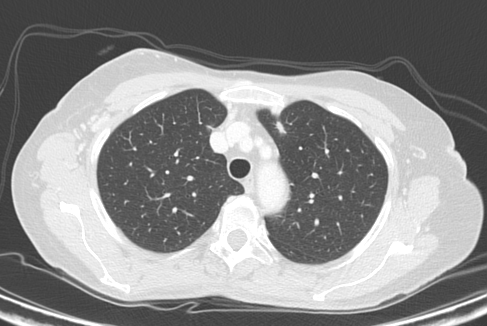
CT of the lungs, transverse slice, lung window (level -600, width 1600 HU).
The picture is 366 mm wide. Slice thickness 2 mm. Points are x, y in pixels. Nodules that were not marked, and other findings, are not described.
On this image: There is a lesion in the left upper lobe, anterior, measuring about 1.1 x 0.6 cm. Location on the image: (280, 127).